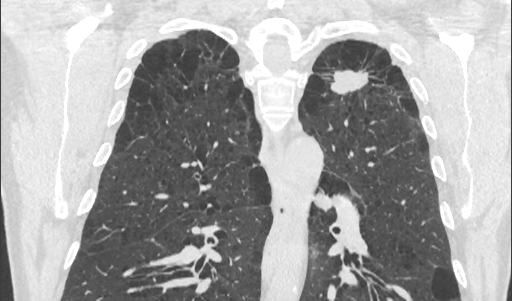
Chest CT, coronal reformat, lung window.
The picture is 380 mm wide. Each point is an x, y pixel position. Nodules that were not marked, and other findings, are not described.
FINDINGS: Solid mass in the left lung, about 2.9 x 1.9 cm. Location on the image: (345, 81).